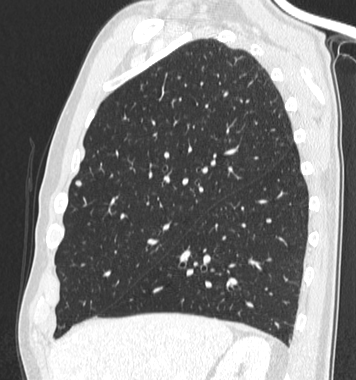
Chest CT, contrast-enhanced, sagittal reformat, lung window.
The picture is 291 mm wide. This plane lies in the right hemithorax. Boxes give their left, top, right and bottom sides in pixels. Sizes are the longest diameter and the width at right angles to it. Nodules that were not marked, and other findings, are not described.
- Findings: A pulmonary nodule is seen in the right mid zone, anterior; it measures about 0.6 x 0.6 cm on this plane.
- Position: left=75, top=180, right=81, bottom=186.
- Impression: Mid zone of the right lung: pulmonary nodule, 0.6 cm in average diameter.